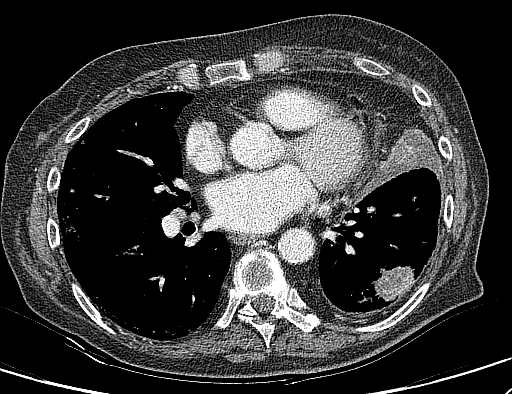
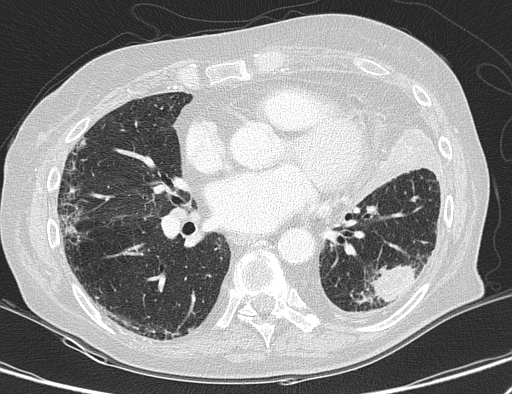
Thoracic CT with intravenous contrast, transverse slice, mediastinal window, then lung window.
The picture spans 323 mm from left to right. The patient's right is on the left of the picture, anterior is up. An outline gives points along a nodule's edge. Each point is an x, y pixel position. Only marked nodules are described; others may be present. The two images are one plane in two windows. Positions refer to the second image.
{"findings": "This slice shows a solid nodule of about 29 x 19 mm in the left lung, posteriorly, in contact with the chest wall pleura.", "appearance": "It is dense throughout, with no ground-glass part. On the soft-tissue window it remains visible, about 60 HU.", "position": "Its edge follows 413,269 406,265 400,265 393,270 384,270 382,272 382,276 371,284 375,289 375,294 384,300 391,300 395,298 401,290 411,286 414,279.", "impression": "29 mm solid nodule in the left lung."}